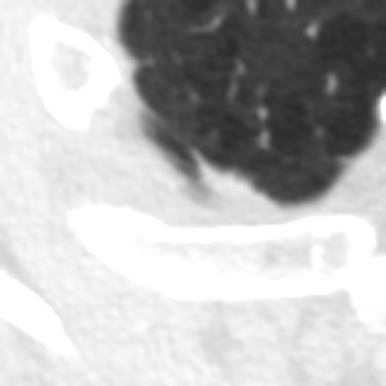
Thoracic CT, series of three enlarged axial images, cranial to caudal, lung window settings.
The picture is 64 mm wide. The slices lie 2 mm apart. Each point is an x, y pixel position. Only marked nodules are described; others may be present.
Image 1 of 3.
A solid nodule is seen in the lung, in contact with the chest wall pleura; it measures about 1.4 x 0.5 cm on this slice. It is dense throughout, with no ground-glass part.
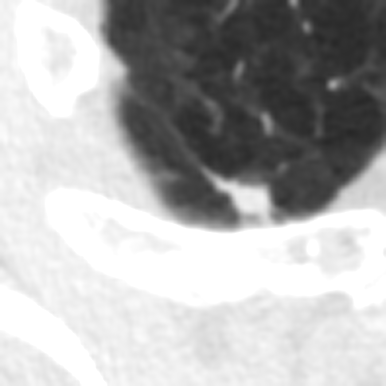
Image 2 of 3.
Solid nodule in the lung, about 0.6 x 0.5 cm. This slice passes near its lower edge. Location on the image: (252, 201).
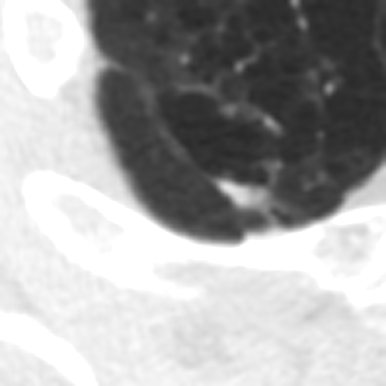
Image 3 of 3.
This slice shows a solid nodule of about 0.9 x 0.6 cm in the lung. It lies at (245, 198).
Summary: Solid nodule in the lung, up to 1.4 cm on these images.